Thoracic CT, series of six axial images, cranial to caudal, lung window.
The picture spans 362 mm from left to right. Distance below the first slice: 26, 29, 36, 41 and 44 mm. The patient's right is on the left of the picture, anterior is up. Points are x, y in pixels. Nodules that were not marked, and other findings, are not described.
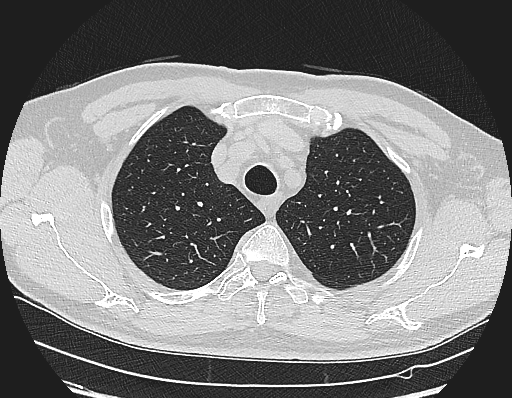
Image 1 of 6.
No nodule is recorded at this level.
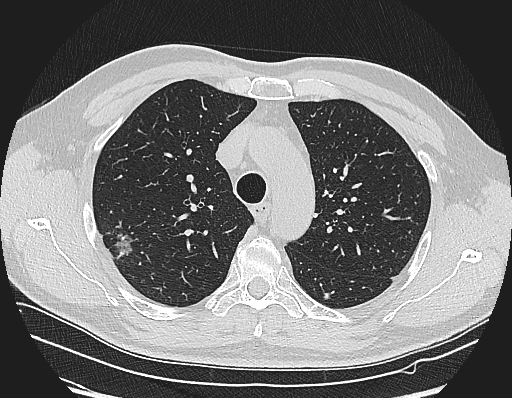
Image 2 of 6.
Solid nodule in the right upper lung, about 1.5 x 1.4 cm. Location on the image: (123, 242).
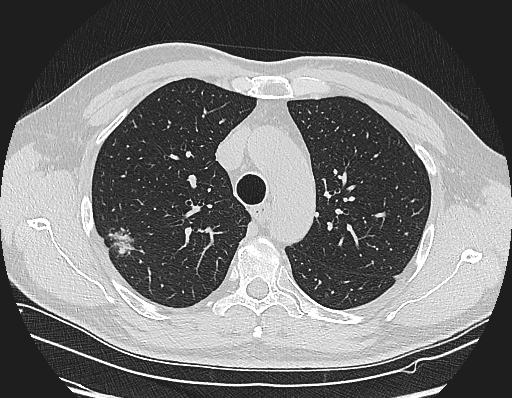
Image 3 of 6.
At this level it is about 2.1 x 1.7 cm. Location on the image: (122, 240).
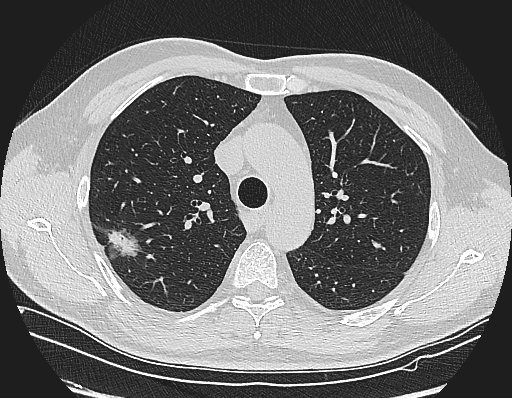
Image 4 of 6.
It measures about 2.6 x 1.6 cm on this slice. Location on the image: (123, 242).
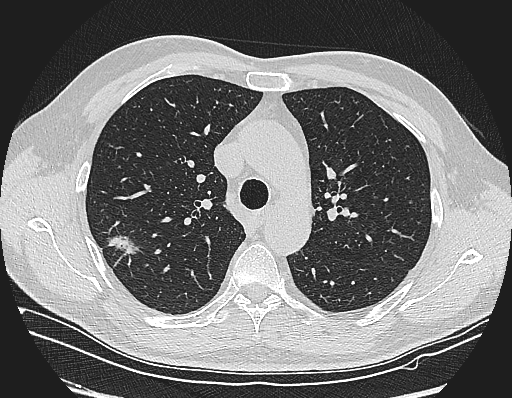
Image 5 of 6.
It measures about 2.2 x 1.2 cm on this slice. Position: (124, 244).
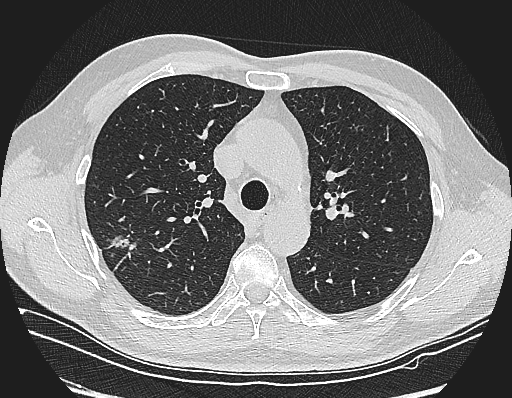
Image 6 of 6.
At this level it is about 1.2 x 0.8 cm. It lies at (118, 242).
Summary: Solid nodule in the right upper zone, up to 2.6 cm on these images.